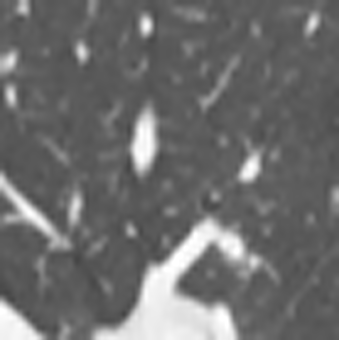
CT of the chest, sagittal reformatted image, magnified, lung window.
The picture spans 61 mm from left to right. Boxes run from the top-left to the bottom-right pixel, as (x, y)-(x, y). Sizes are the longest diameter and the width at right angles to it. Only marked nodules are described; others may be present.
- Findings: A solid lesion is seen in the lung; it measures about 9 x 5 mm on this plane.
- Position: It lies within (212, 229)-(256, 263).
- Impression: Solid lesion in the lung, 7 mm in average diameter.